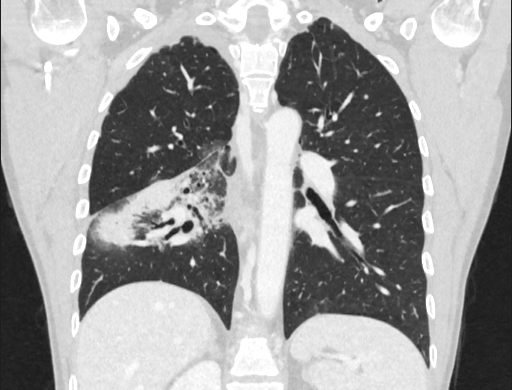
Thoracic CT, coronal reconstruction, lung window.
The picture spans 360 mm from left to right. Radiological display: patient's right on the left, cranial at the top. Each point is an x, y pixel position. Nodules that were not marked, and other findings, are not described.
Findings: This plane shows a nodule of about 4 mm in the left upper lobe. It lies at (366, 96).
Impression: Nodule in the left upper lobe, mean diameter 4 mm.